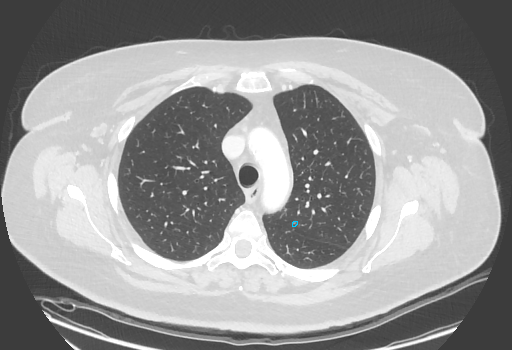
Thoracic CT, transverse slice through the upper lungs, lung window (level -600, width 1600 HU).
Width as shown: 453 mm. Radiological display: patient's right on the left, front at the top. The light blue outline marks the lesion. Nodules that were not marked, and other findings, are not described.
FINDINGS: Nodule in the left upper lung, posteriorly, about 4 mm.